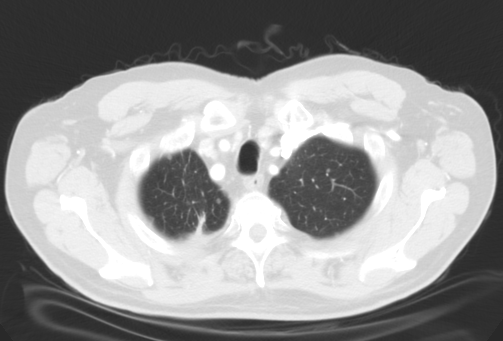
CT of the lungs with intravenous contrast, transverse slice, lung window (level -550, width 1400 HU).
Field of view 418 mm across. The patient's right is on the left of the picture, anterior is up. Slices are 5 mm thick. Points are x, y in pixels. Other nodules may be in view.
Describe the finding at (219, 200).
Lung nodule in the right lung, about 4 mm.
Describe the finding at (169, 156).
Lung nodule in the right lung, anteriorly, peripheral, about 4 mm.
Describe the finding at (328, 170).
Lung nodule in the left apical zone, away from the chest wall, about 3 mm.